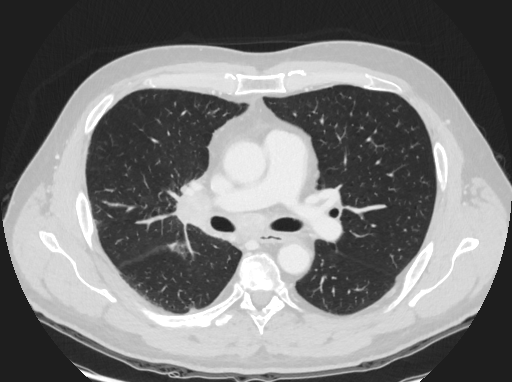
CT of the lungs, series of five axial images, cranial to caudal, lung window (level -450, width 1500 HU).
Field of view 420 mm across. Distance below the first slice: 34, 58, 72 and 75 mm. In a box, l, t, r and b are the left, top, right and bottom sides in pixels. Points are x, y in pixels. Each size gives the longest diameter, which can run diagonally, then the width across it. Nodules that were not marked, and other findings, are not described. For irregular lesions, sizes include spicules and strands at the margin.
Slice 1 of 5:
An irregular solid lung mass is seen in the right lung; it measures about 4.4 x 3.0 cm on this slice. It lies within l=176, t=192, r=217, b=235.
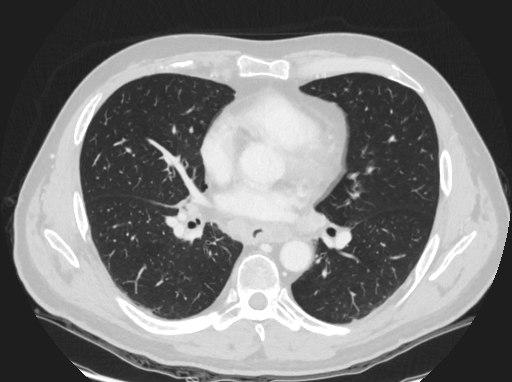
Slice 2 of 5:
There is a solid lung mass in the mid zone of the right lung, measuring about 1.2 x 0.9 cm. Location on the image: l=186, t=203, r=198, b=215.
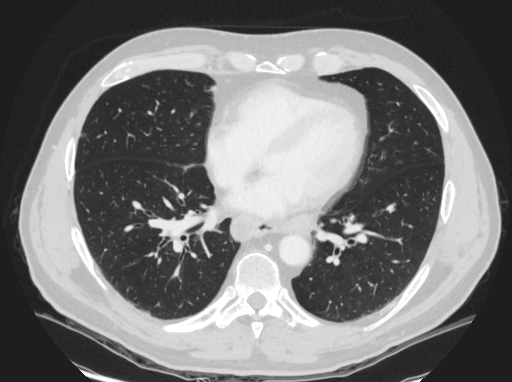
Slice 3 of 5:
No nodule is marked on this slice.
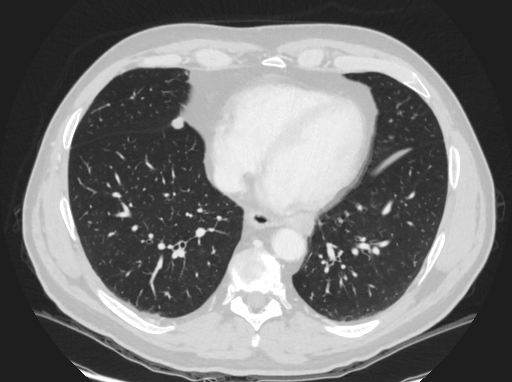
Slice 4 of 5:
Oval solid pulmonary nodule in the lower zone of the right lung, anterior, about 1.0 x 0.8 cm. Its bounding box is l=173, t=117, r=183, b=127.
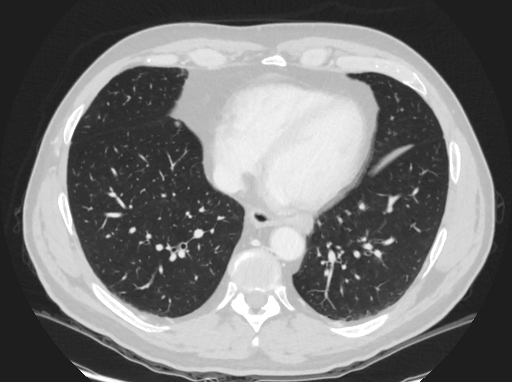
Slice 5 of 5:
This slice shows a solid pulmonary nodule of about 0.4 x 0.4 cm in the lower zone of the right lung, anterior. It is larger on the slices above. Location on the image: (177, 124).
Summary: These slices show three lesions in the right lung.